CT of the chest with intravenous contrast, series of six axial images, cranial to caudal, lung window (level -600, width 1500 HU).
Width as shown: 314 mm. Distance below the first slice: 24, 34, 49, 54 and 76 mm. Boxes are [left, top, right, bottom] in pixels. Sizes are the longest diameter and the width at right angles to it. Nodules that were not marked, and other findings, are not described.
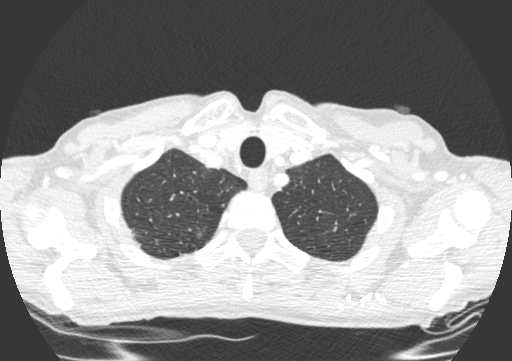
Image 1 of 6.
No nodule is marked on this slice.
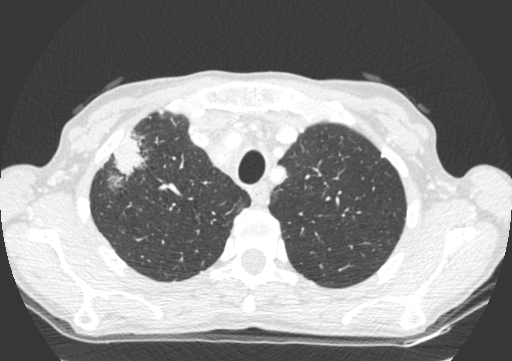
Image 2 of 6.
There is a solid mass in the right upper zone, measuring about 25 by 19 mm. It is larger on the slices below. Location on the image: [114, 132, 143, 170].
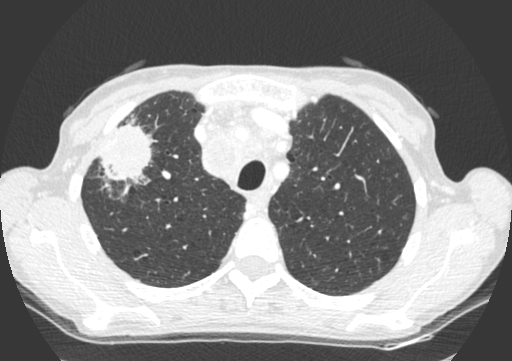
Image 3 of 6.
At this level it is about 36 by 30 mm. It is of uniform soft-tissue density and hides the vessels within it. Position: [100, 124, 151, 180].
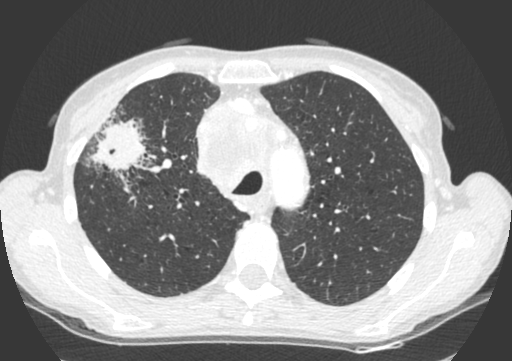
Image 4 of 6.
About 34 by 30 mm here. It lies within [93, 120, 144, 170].
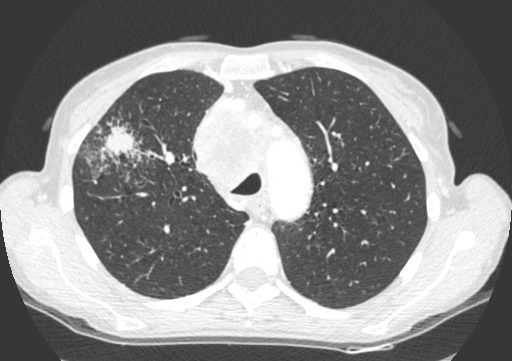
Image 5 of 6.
The mass measures about 23 by 21 mm here. It is larger on the slices above. Location on the image: [105, 127, 140, 158].
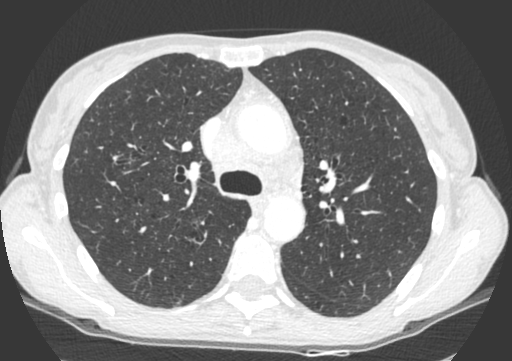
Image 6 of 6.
No nodule is recorded at this level.
Conclusion: Solid mass in the upper zone of the right lung. It measures 36 by 30 mm on its widest slice and 38 mm from top to bottom, volume about 22 mL.